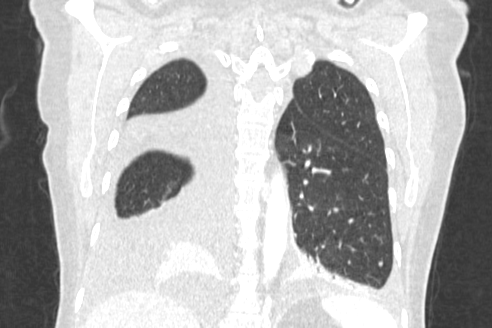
Chest CT with intravenous contrast, coronal reconstruction, lung window (level -600, width 1500 HU).
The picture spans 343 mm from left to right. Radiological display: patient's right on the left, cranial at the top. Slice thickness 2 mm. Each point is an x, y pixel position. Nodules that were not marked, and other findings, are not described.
A nodule is seen in the left lower lobe; it measures about 5 x 3 mm on this plane. It lies at (381, 262).